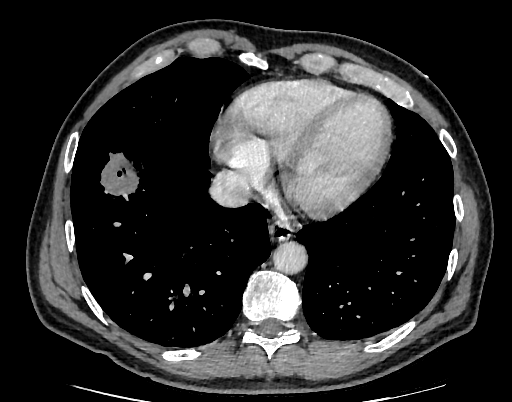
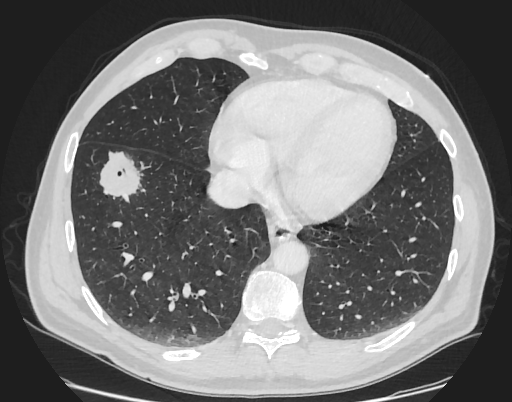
Chest CT, axial slice, shown in a soft-tissue window and a lung window.
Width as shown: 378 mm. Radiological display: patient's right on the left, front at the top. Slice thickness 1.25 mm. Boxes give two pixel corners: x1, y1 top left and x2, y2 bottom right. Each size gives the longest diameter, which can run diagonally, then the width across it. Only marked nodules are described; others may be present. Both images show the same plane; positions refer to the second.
FINDINGS: Solid mass in the lower zone of the right lung, surrounded by aerated lung, about 4.2 x 3.3 cm. A small air space lies inside it, an air bronchogram or a cavity. Position: x1=99 y1=150 x2=143 y2=203.
Summary: Solid mass in the right lower zone, 4.2 cm.